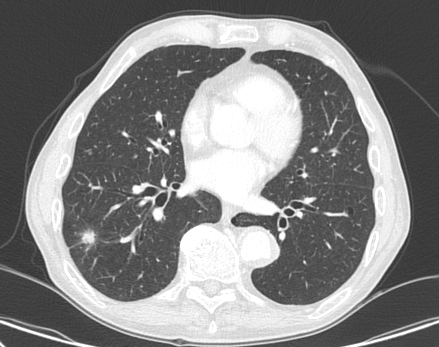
CT of the chest with intravenous contrast, axial slice, lung window.
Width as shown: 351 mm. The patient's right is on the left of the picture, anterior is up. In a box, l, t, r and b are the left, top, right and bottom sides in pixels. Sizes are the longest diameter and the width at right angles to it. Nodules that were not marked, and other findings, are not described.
Description: This slice shows a solid lung nodule of about 1.5 x 1.4 cm in the right lung, posteriorly. It is larger on the slices above. Location on the image: l=79, t=229, r=95, b=245.